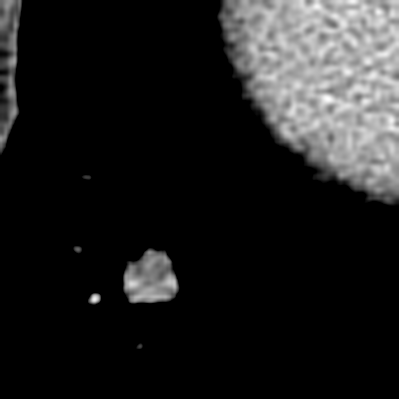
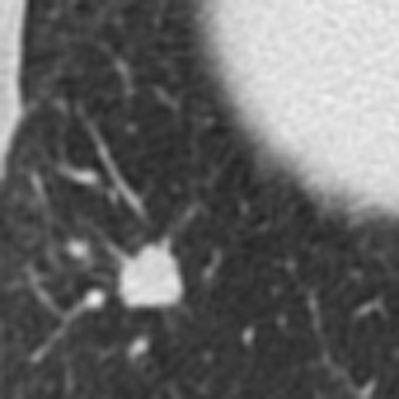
Thoracic CT, enlarged axial slice, mediastinal window, then lung window.
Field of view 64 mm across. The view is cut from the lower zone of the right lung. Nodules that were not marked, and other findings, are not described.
{"findings": "A solid lung nodule is seen in the right lower zone, surrounded by aerated lung; it measures about 13 x 11 mm on this slice.", "impression": "Solid lung nodule in the right lower lung, 13 mm."}